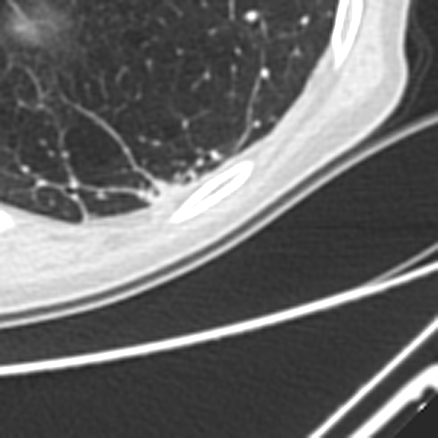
Chest CT, series of seven enlarged axial images, cranial to caudal, lung window.
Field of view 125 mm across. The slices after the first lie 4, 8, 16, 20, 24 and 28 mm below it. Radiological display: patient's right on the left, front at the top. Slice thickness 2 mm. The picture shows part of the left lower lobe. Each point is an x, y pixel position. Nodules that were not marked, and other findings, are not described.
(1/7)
Solid lung nodule in the left lower lobe, about 10 x 5 mm. This slice passes near its upper edge. Location on the image: (163, 189).
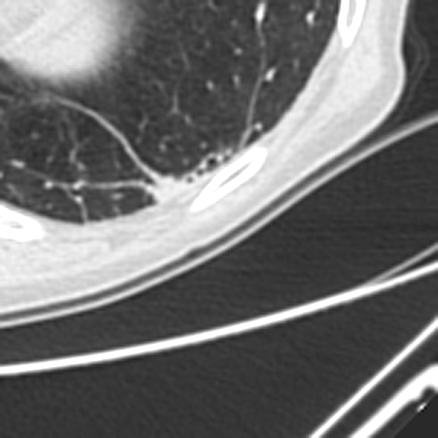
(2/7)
A solid lung nodule is seen in the left lower lobe; it measures about 12 x 7 mm on this slice.
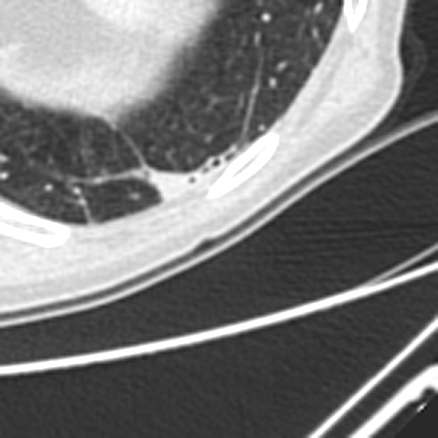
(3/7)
There is a solid lung nodule in the left lower lobe, measuring about 12 x 8 mm.
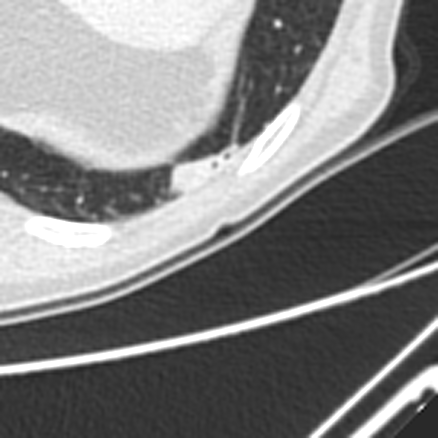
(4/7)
A lobulated or irregular solid lung nodule is seen in the left lower lobe, abutting the pleura; it measures about 22 x 7 mm on this slice.
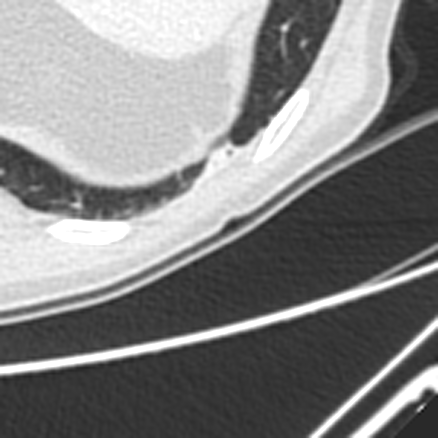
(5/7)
Elongated solid lung nodule in the left lower lobe, abutting the pleura, about 19 x 6 mm.
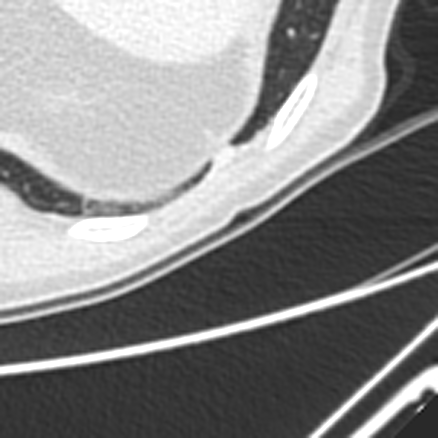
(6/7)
There is a solid lung nodule in the left lower lobe, measuring about 13 x 6 mm.
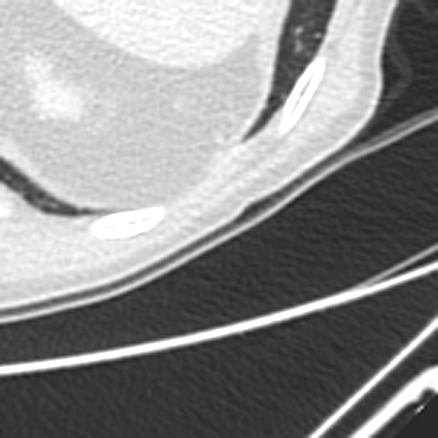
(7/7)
There is a solid lung nodule in the left lower lobe, measuring about 11 x 3 mm. This slice passes near its lower edge.
Conclusion: Solid lung nodule in the left lower lobe. It has a volume of about 2 mL and a craniocaudal extent of 31 mm.